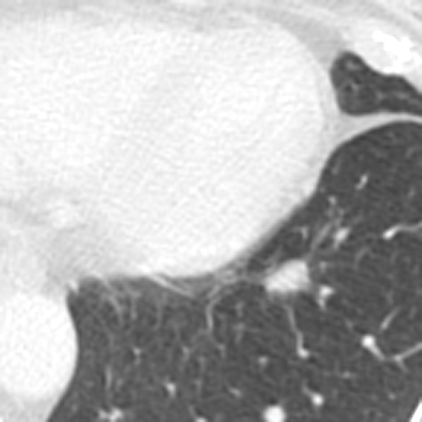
Thoracic CT, magnified axial image, lung window (level -600, width 1600 HU).
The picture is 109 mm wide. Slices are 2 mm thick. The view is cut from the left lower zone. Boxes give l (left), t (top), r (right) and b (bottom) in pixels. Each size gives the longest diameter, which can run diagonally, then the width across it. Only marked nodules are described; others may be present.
There is a solid pulmonary nodule in the left lower lung, measuring about 1.3 x 1.0 cm. Its bounding box is l=265, t=259, r=310, b=296.